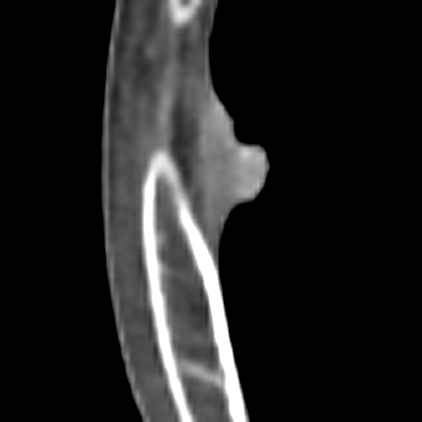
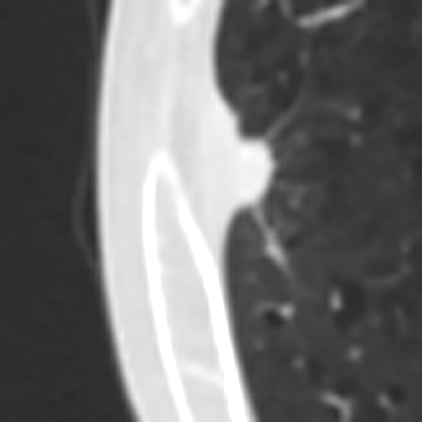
CT of the lungs, targeted axial image, shown in a soft-tissue window and a lung window.
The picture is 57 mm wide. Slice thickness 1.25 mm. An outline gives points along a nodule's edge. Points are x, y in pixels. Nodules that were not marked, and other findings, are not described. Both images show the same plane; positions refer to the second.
Findings: Solid nodule in the lung, against the costal pleura, about 11 by 7 mm. It is dense throughout, with no ground-glass part. Its edge follows (263, 144) (240, 144) (227, 162) (230, 215) (260, 204) (272, 154).
IMPRESSION: Solid nodule in the lung, 11 mm.